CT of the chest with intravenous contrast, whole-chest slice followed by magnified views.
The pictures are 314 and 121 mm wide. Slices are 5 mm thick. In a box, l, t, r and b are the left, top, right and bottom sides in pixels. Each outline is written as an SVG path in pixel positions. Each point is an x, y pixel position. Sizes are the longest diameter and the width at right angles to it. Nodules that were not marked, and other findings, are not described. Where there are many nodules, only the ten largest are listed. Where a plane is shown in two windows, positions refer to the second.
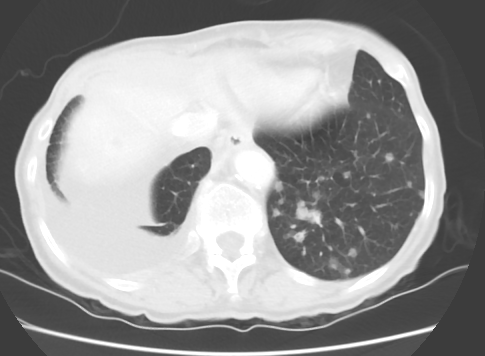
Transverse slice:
This slice shows many nodules. (1) 0.6 x 0.6 cm nodule in the left lower zone, within l=272, t=208, r=280, b=217. (2) 0.8 x 0.6 cm nodule in the left lower zone, within l=275, t=180, r=283, b=191. (3) Solid nodule, 1.1 x 0.8 cm, in the left lower lobe, posterior, outline M306 230L296 234L293 237L295 240L299 241L301 245L303 238L307 232Z. (4) 2.0 x 1.4 cm solid nodule in the left lower lobe, posterior, outline M300 200L296 204L295 216L299 219H304L318 224L320 221V213L310 210L306 206L305 201Z. (5) Nodule, 0.6 x 0.4 cm, in the left lower zone, posterior, within l=329, t=264, r=338, b=271. (6) 0.7 x 0.4 cm nodule in the lower zone of the left lung, surrounded by aerated lung, within l=341, t=172, r=351, b=178. (7) Nodule, 0.7 x 0.7 cm, in the lower zone of the left lung, posterior, within l=347, t=248, r=356, b=257. (8) 0.6 x 0.4 cm nodule in the left lower lung, anteriorly, at (369, 115). (9) 0.6 x 0.5 cm nodule in the left lower lung, away from the chest wall, within l=385, t=153, r=393, b=160. (10) Nodule, 0.8 x 0.5 cm, in the left lower zone, against the costal pleura, within l=417, t=189, r=424, b=200.
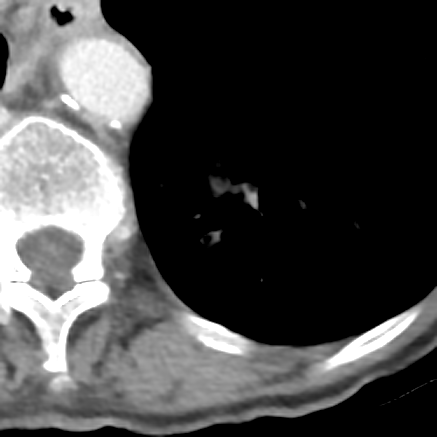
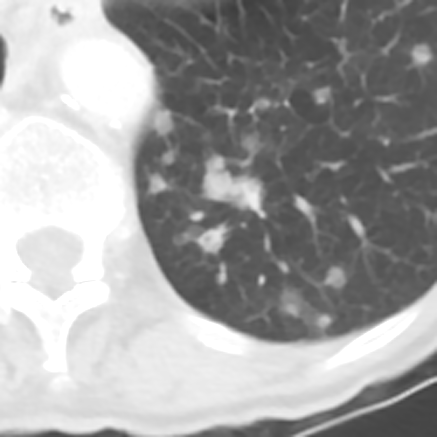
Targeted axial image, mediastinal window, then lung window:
This slice shows many nodules. (1) 0.6 x 0.6 cm nodule, outline M153 173L147 187L152 195H160L167 190V180L162 174Z. (2) Nodule, 0.8 x 0.6 cm, outline M167 108L154 118V126L162 134L174 127V115Z. (3) Nodule, 0.5 x 0.4 cm, within l=161, t=147, r=176, b=163. (4) 1.0 x 0.8 cm solid nodule, outline M227 225L204 234L197 241L215 259L229 231Z. (5) 2.0 x 1.4 cm solid nodule, outline M214 154L203 165L201 192L211 200H222L256 211L261 203V186L236 177L228 169L226 158L222 154Z. (6) Nodule, 0.6 x 0.4 cm, within l=245, t=134, r=258, b=153. (7) 0.7 x 0.4 cm nodule, outline M281 309L302 321L300 304H288Z. (8) Nodule, 0.7 x 0.4 cm, surrounded by aerated lung, outline M331 90L321 89L311 94L309 99L316 104H325L332 95Z. (9) 0.7 x 0.7 cm nodule, outline M334 266L325 272L323 282L331 289H341L345 285V275L340 267Z. (10) Nodule, 0.6 x 0.5 cm, away from the chest wall, outline M414 47L412 53L417 62L431 59L427 45Z.
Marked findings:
These slices show multiple nodules in the left lung.